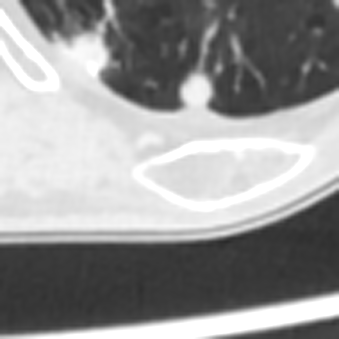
CT of the lungs, magnified axial slice, lung window settings.
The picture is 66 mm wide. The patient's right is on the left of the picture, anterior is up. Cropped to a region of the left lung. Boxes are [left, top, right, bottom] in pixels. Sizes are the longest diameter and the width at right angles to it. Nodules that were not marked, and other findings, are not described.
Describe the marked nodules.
This slice shows at least two nodules. (1) 13 by 11 mm cluster of touching nodules or irregular nodule in the left lung, within [54, 21, 113, 77]. (2) 8 by 6 mm solid lung nodule in the left lung, against the costal pleura, within [182, 75, 213, 110].